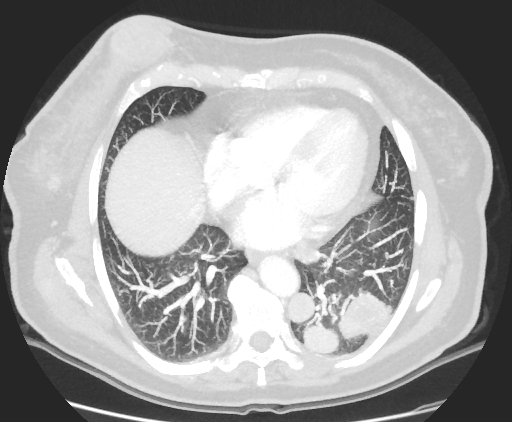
Chest CT with intravenous contrast, 9 mm axial MIP, lung window (level -500, width 1500 HU).
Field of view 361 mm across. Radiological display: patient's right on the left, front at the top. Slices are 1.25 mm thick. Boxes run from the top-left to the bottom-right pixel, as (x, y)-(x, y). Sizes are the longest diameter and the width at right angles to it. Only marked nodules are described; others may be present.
On this image: This projection shows four pulmonary lesions. (1) Solid lung nodule, 24 by 21 mm, in the left basal lung, posterior, within (286, 291)-(315, 323). (2) Solid lung nodule, 20 by 18 mm, in the basal zone of the left lung, within (293, 240)-(321, 265). (3) 27 by 22 mm solid lung nodule in the left basal lung, posterior, within (304, 325)-(339, 354). (4) 41 by 29 mm solid mass in the left basal zone, posteriorly, within (339, 293)-(391, 340).
Conclusion: Multiple pulmonary lesions in the left lung, up to 41 mm here.